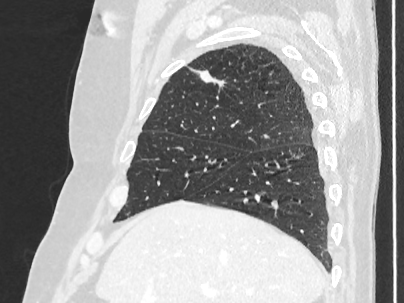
Thoracic CT, contrast-enhanced, sagittal reformatted image, lung window.
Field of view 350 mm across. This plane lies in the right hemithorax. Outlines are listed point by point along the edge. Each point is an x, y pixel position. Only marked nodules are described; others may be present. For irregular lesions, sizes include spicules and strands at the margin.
- Findings: Solid lung nodule in the right upper lobe, about 26 by 10 mm.
- Appearance: It is dense throughout, with no ground-glass part.
- Position: Its outline runs through 198,71 203,79 203,81 213,81 214,83 219,83 221,86 225,83 225,81 219,81 217,79 212,78 211,75 209,74 209,71.